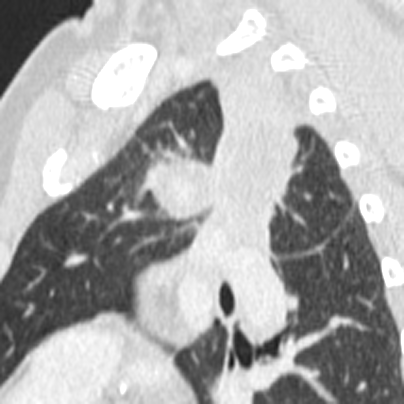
CT of the lungs, enlarged sagittal reconstruction, lung window (level -500, width 1500 HU).
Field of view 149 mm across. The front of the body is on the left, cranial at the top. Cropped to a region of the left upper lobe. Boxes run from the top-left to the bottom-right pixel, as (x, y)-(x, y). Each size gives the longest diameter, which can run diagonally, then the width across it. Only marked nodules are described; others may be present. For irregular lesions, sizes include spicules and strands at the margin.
FINDINGS: Irregularly shaped solid mass in the left upper lobe, about 6.4 x 4.3 cm. Its bounding box is (189, 79)-(306, 240).
Summary: 6.4 cm solid mass in the left upper lobe.